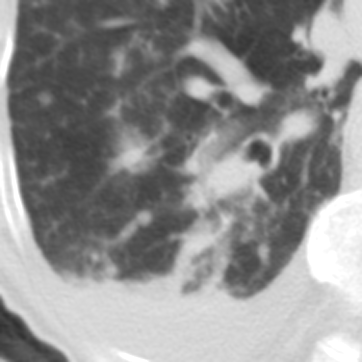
Chest CT, magnified axial image, lung window (level -500, width 1500 HU).
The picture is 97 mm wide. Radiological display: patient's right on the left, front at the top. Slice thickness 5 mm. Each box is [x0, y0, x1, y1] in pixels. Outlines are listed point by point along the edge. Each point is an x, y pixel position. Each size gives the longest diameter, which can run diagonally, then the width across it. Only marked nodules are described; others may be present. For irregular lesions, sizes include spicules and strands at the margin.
On this image: At least five lesions are seen on this slice. (1) 0.4 x 0.4 cm nodule, close to the pleura, within [40, 92, 53, 105]. (2) 1.4 x 1.2 cm solid nodule, outline 119,125 111,135 114,148 108,167 139,172 147,163 143,137 134,125. (3) 0.7 x 0.4 cm nodule, surrounded by aerated lung, outline 138,210 136,220 154,230 153,215 148,210. (4) Irregular mass or group of merging nodules, 6.6 x 5.9 cm, outline 214,133 187,161 166,276 114,264 59,273 109,328 170,351 265,342 305,277 299,264 259,291 220,282 242,171. (5) Nodule, 0.5 x 0.4 cm, close to the pleura, within [256, 245, 269, 263].
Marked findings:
Multiple pulmonary lesions, up to 6.6 cm here.